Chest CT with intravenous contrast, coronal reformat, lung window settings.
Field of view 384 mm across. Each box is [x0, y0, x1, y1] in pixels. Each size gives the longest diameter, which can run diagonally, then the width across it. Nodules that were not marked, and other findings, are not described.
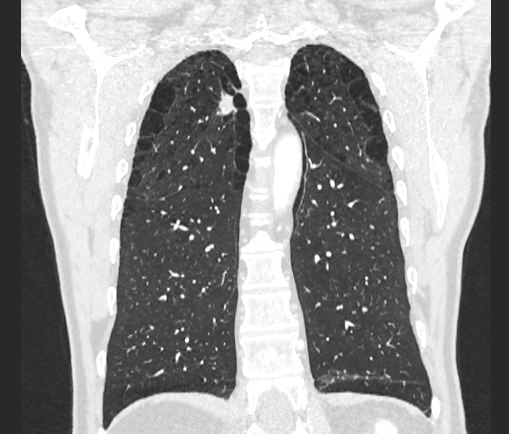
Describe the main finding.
There is a solid nodule in the right upper zone, measuring about 1.6 x 1.4 cm.
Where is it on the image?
Its bounding box is [220, 94, 236, 113].